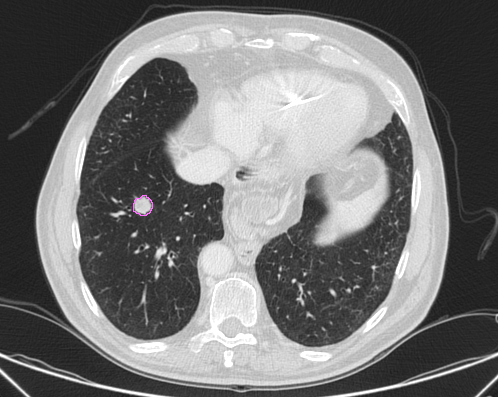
CT of the lungs with intravenous contrast, axial image at the level of the lower lung zones, lung window settings.
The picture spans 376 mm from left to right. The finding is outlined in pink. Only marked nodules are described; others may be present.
Description: There is a solid nodule in the lower zone of the right lung, surrounded by aerated lung, measuring about 14 by 13 mm. It is of uniform soft-tissue density and hides the vessels within it.
Impression: 14 mm solid nodule in the lower zone of the right lung.